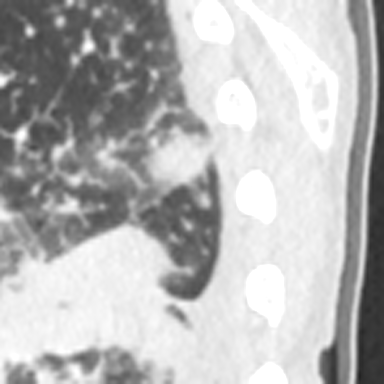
Thoracic CT, enlarged sagittal reconstruction, lung window settings.
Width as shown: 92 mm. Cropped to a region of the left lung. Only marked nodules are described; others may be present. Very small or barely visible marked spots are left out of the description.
Description: There is a lesion in the left lung, measuring about 16 x 13 mm.
IMPRESSION: 16 mm lesion in the left lung.